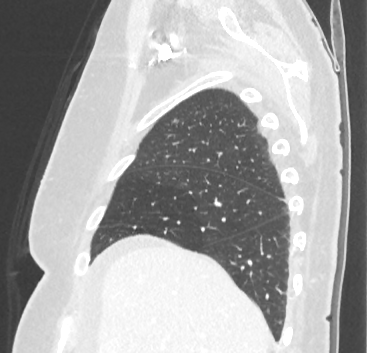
Thoracic CT, contrast-enhanced, sagittal reformatted image, lung window.
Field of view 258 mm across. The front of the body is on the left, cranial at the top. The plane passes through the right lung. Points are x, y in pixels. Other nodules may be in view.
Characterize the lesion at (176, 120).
Nodule in the right upper lobe, about 5 mm.